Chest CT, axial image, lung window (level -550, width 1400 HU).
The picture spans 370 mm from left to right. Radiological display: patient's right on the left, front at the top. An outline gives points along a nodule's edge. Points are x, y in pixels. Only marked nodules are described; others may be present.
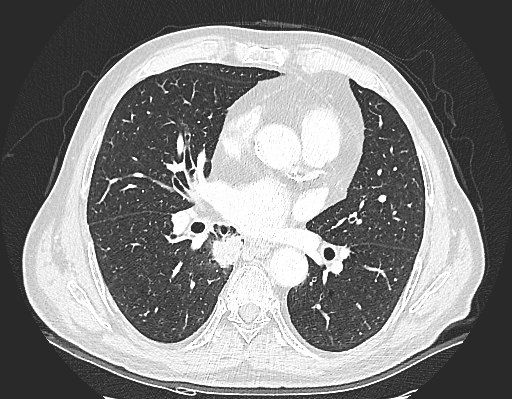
A solid mass is seen in the mid zone of the right lung; it measures about 28 x 21 mm on this slice. Its outline runs through 239,234 234,234 227,238 217,240 213,243 212,256 223,268 227,268 233,265 242,249 242,241 240,239.